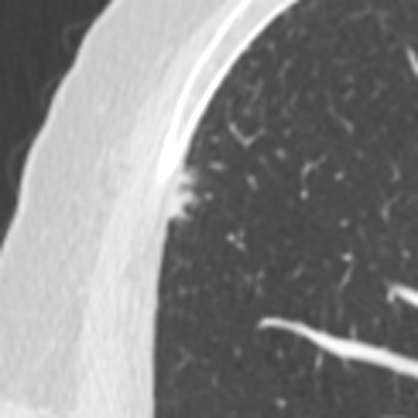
Thoracic CT, series of four enlarged axial images, cranial to caudal, lung window.
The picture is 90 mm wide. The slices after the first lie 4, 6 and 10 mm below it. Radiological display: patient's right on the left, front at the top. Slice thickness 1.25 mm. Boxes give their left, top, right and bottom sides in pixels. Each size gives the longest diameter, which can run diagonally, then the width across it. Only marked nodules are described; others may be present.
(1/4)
A lesion is seen in the lung; it measures about 12 by 6 mm on this slice. Position: left=171, top=168, right=198, bottom=222.
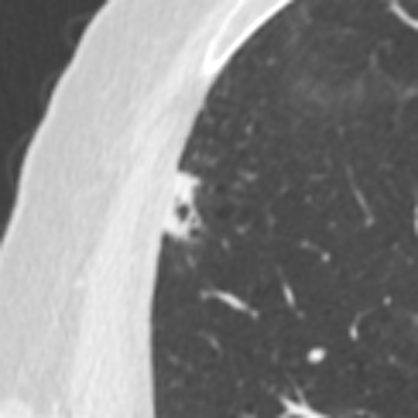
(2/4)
There is a lesion in the lung, against the costal pleura, measuring about 16 by 10 mm. Its bounding box is left=164, top=171, right=203, bottom=245.
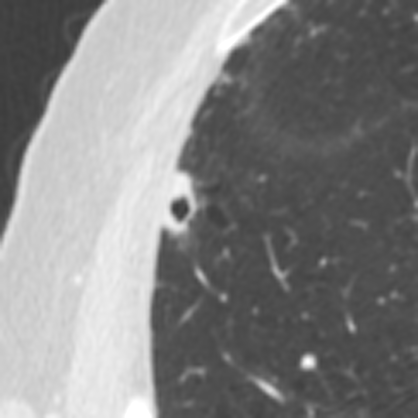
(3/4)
A lesion is seen in the lung; it measures about 14 by 7 mm on this slice. Position: left=164, top=172, right=194, bottom=235.
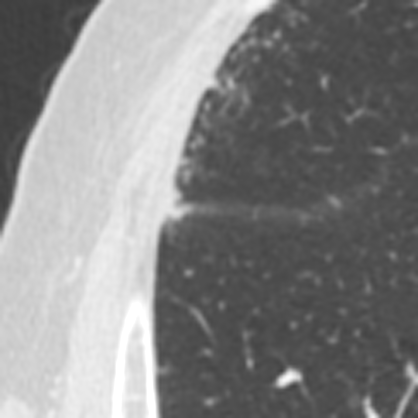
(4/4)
A lesion is seen in the lung; it measures about 9 by 6 mm on this slice. This slice passes near its lower edge. It lies within left=165, top=186, right=194, bottom=227.
Conclusion: Lesion in the lung. It measures 16 by 10 mm on its widest slice and 11 mm from top to bottom, volume about 830 mm³.